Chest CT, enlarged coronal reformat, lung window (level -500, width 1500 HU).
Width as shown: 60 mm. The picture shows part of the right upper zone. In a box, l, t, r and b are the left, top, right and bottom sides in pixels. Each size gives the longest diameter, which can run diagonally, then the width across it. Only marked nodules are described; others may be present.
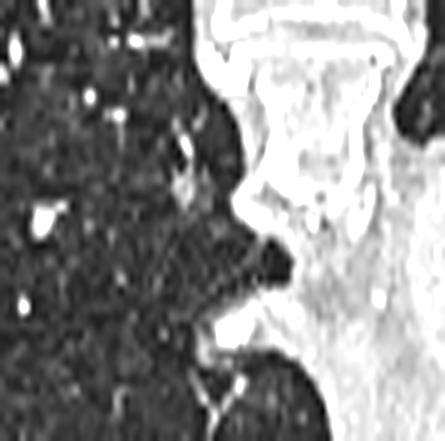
- Findings: This plane shows a nodule of about 5 by 3 mm in the upper zone of the right lung.
- Position: l=176, t=175, r=204, b=208.
- Impression: Nodule in the right upper lung, 4 mm in average diameter.